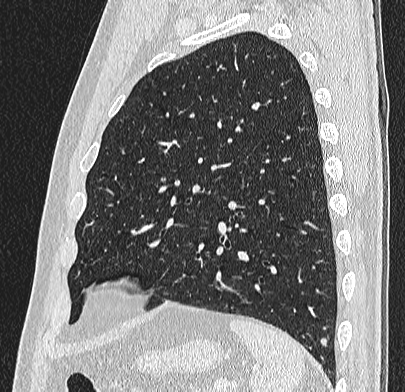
Thoracic CT with intravenous contrast, sagittal reconstruction, lung window settings.
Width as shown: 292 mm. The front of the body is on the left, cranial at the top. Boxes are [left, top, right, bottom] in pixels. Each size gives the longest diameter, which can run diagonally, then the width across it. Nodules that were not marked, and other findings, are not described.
On this image: A solid nodule is seen in the lower lobe, posteriorly; it measures about 6 mm on this plane. Position: [321, 338, 327, 344].